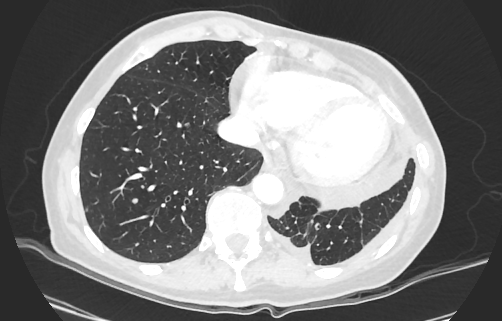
CT of the lungs, axial image, lung window (level -550, width 1400 HU).
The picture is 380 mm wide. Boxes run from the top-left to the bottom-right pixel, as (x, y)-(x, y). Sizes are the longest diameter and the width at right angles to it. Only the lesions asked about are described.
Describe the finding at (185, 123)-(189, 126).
Pulmonary nodule in the lower zone of the right lung, about 0.3 x 0.3 cm.
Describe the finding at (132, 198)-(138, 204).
Pulmonary nodule in the right lower lung, away from the chest wall, about 0.6 x 0.5 cm.